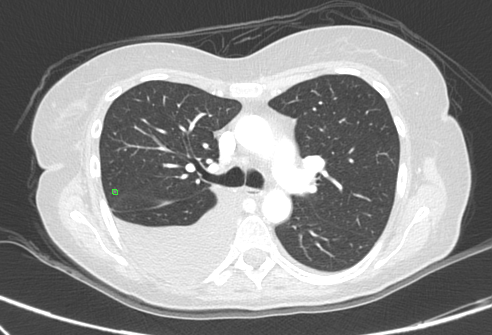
CT of the chest, axial image, lung window settings.
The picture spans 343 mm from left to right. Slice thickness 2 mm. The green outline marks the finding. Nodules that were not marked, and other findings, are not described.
This slice shows a nodule of about 3 mm in the right lung, posteriorly, subpleural. Distance to the pleura is about 6 mm.